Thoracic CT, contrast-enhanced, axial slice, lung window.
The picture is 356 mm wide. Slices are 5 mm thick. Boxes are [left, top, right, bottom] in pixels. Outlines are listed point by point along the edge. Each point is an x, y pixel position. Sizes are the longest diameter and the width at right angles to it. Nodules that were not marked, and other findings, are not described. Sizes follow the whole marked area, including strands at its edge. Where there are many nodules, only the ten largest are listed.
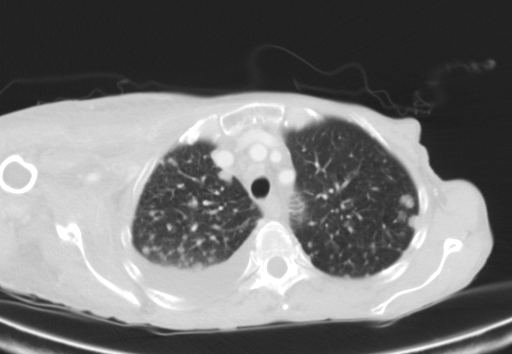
Numerous pulmonary nodules are seen on this slice. (1) Pulmonary nodule, 8 x 6 mm, in the right upper lung, posteriorly, against the costal pleura, within [142, 244, 149, 255]. (2) Pulmonary nodule, 9 x 5 mm, in the right upper lung, anterior, against the costal pleura, within [167, 158, 177, 166]. (3) 15 x 8 mm irregular nodule or cluster of touching nodules in the right upper zone, posterior, abutting the pleura, within [177, 246, 189, 266]. (4) 9 mm pulmonary nodule in the right upper zone, surrounded by aerated lung, within [187, 198, 198, 210]. (5) 8 x 5 mm pulmonary nodule in the right upper lung, posteriorly, in contact with the chest wall pleura, within [192, 262, 203, 268]. (6) 11 x 6 mm irregular nodule or cluster of touching nodules in the right upper lung, posterior, in contact with the chest wall pleura, within [203, 251, 216, 262]. (7) Pulmonary nodule, 12 x 7 mm, in the upper zone of the right lung, anteriorly, against the mediastinum or hilum, within [219, 170, 232, 182]. (8) Pulmonary nodule, 8 mm, in the upper zone of the left lung, against the costal pleura, within [397, 211, 407, 221]. (9) Pulmonary nodule, 11 x 10 mm, in the upper zone of the left lung, abutting the pleura, outline 404,195 401,198 400,202 406,208 412,207 414,205 414,201 411,195. (10) 11 x 8 mm pulmonary nodule in the left upper zone, in contact with the chest wall pleura, within [408, 214, 418, 228].